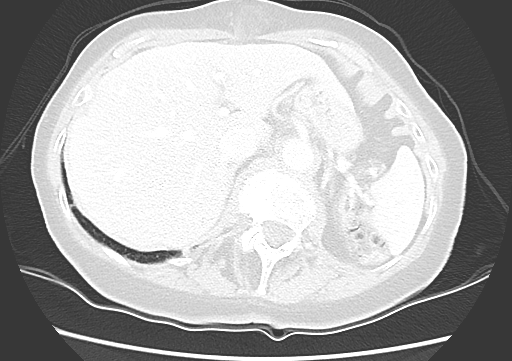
CT of the chest with intravenous contrast, axial image, lung window (level -600, width 1500 HU).
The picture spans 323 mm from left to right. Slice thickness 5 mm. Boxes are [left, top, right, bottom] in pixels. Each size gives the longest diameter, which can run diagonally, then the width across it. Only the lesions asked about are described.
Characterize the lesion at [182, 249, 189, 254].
Nodule in the right lower lobe, posteriorly, in contact with the chest wall pleura, about 5 x 3 mm.